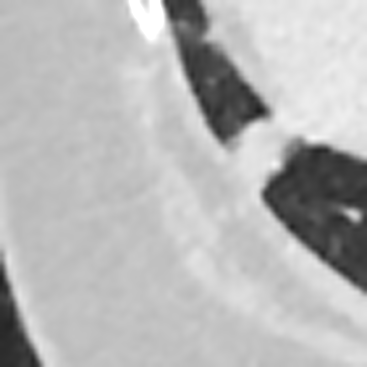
CT of the chest, axial slice, magnified, lung window settings.
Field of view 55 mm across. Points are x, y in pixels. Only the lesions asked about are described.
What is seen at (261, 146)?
Solid nodule, about 11 by 7 mm. It is of uniform soft-tissue density and hides the vessels within it.